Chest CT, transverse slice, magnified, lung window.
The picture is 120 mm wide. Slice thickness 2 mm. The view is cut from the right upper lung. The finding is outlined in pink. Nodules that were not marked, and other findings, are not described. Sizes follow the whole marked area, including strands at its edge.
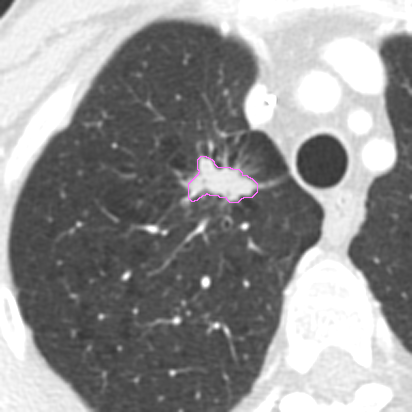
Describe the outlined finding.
Irregularly shaped solid lung nodule in the right upper zone, about 20 x 14 mm.
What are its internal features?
It is of uniform soft-tissue density and hides the vessels within it.